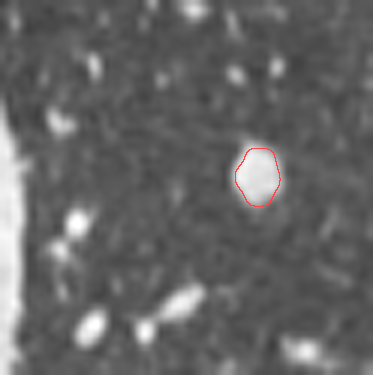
Thoracic CT, magnified coronal reconstruction, lung window (level -600, width 1600 HU).
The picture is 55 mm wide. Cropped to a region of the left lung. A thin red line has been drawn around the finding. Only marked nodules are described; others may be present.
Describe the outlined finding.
This plane shows a solid nodule of about 0.8 x 0.6 cm in the left lung.